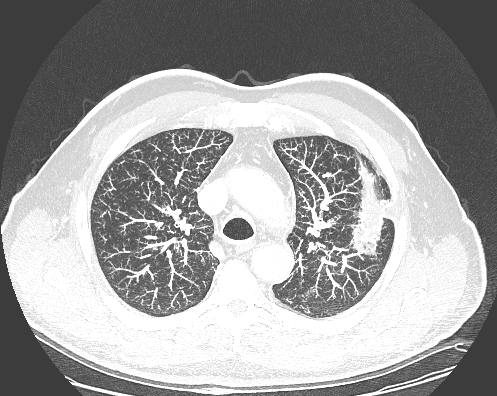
CT of the lungs with intravenous contrast, 9 mm axial MIP, lung window.
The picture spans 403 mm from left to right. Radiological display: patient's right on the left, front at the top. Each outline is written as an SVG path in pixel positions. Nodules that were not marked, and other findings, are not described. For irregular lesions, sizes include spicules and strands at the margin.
On this image: There is a lung mass in the left upper lobe, measuring about 8.0 x 4.2 cm. Outline: M359 159L361 210L354 217L359 219L349 225L354 228L352 248L358 254L376 256L384 218H396V200L391 203L382 197L374 174L368 173Z.
Summary: Lung mass in the left upper lobe, 8.0 cm.